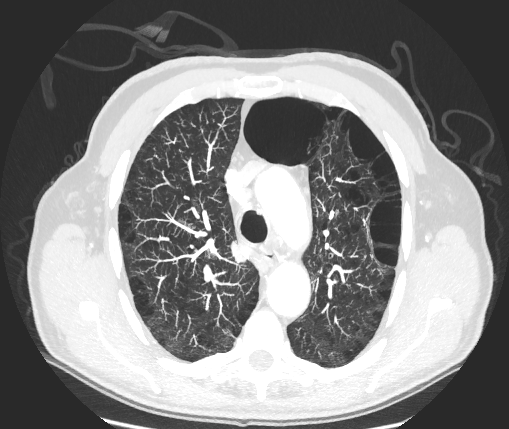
CT of the chest with intravenous contrast, 9 mm axial MIP, lung window (level -550, width 1400 HU).
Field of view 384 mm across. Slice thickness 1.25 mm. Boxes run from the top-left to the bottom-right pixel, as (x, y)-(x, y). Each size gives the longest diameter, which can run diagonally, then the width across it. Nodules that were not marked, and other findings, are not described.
There is a solid nodule in the right upper zone, measuring about 18 x 12 mm. Its bounding box is (231, 241)-(249, 263).